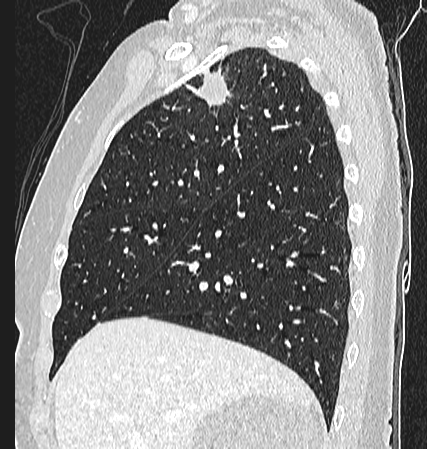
Chest CT, contrast-enhanced, sagittal reconstruction, lung window.
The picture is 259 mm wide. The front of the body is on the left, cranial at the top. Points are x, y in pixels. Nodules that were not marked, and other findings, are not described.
FINDINGS: A solid nodule is seen in the upper lobe; it measures about 21 x 17 mm on this plane. It is dense throughout, with no ground-glass part. Position: (214, 89).
Impression: Solid nodule in the upper lobe, 21 mm.